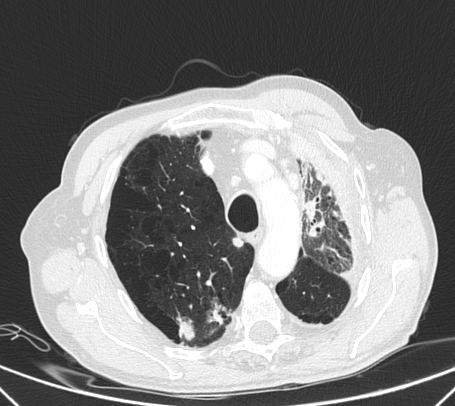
CT of the lungs, contrast-enhanced, six axial slices from top to bottom, lung window.
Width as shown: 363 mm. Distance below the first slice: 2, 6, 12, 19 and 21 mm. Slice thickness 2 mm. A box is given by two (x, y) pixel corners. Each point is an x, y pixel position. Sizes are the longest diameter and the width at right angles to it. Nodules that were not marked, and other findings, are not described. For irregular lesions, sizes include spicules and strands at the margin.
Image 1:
At least three nodules are seen on this slice. (1) Solid nodule, 20 by 16 mm, in the right upper lung, posterior, subpleural, within (179, 318)-(195, 341). (2) 19 by 14 mm cluster of touching nodules or irregular nodule, posterior, within (209, 305)-(226, 323). (3) Solid nodule, 9 mm, within (232, 238)-(243, 247).
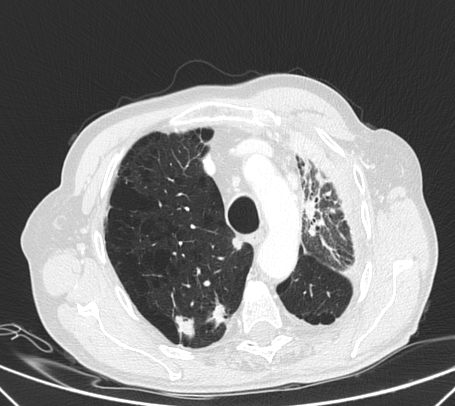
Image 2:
There are three pulmonary nodules on this slice. (1) Solid nodule, 22 by 16 mm, in the right upper lung, posteriorly, close to the pleura, within (175, 316)-(195, 337). (2) 24 by 11 mm solid nodule, posterior, within (213, 298)-(226, 328). (3) 10 by 10 mm solid nodule, within (232, 237)-(243, 249).
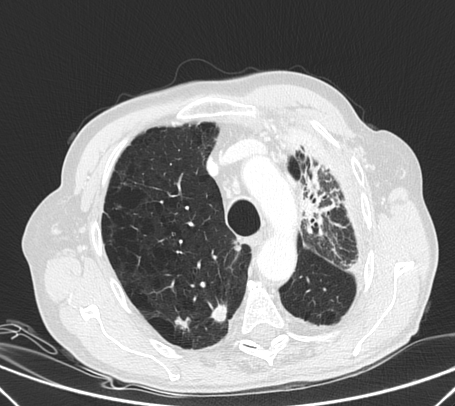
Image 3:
At least three nodules are seen on this slice. (1) Irregular nodule or cluster of touching nodules, 12 by 10 mm, in the right upper zone, posterior, within (174, 316)-(188, 329). (2) 17 by 14 mm solid nodule, posteriorly, within (210, 304)-(227, 322). (3) 8 by 5 mm irregular nodule or cluster of touching nodules, within (235, 241)-(241, 251).
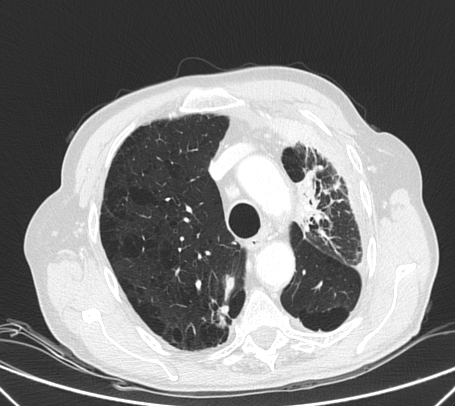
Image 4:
This slice shows at least three nodules. (1) Cluster of touching nodules or irregular nodule, 11 by 9 mm, posterior, within (216, 315)-(225, 328). (2) Solid nodule, 8 mm, posteriorly, within (219, 306)-(228, 315). (3) 21 by 8 mm solid nodule, posterior, within (225, 275)-(234, 301).
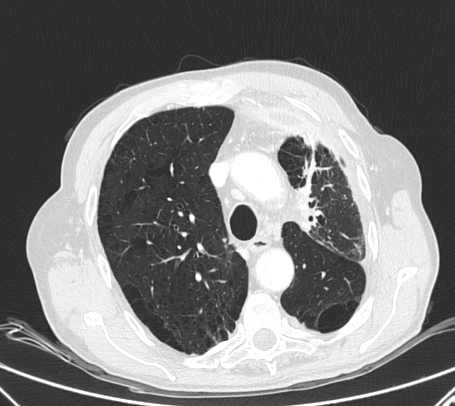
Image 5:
An irregular nodule or cluster of touching nodules is seen in the lung; it measures about 7 by 4 mm on this slice. It is larger on the slices below. Position: (224, 240).
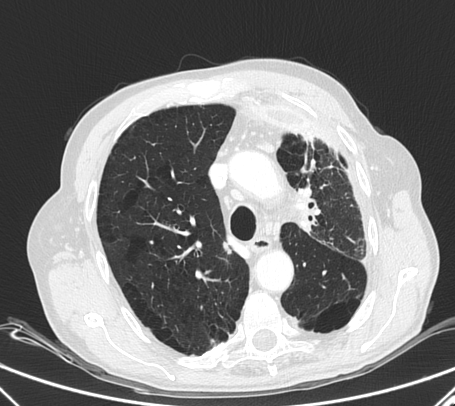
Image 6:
There is a nodule in the lung, measuring about 11 by 5 mm. Its bounding box is (223, 242)-(231, 253).
Conclusion: Multiple pulmonary nodules.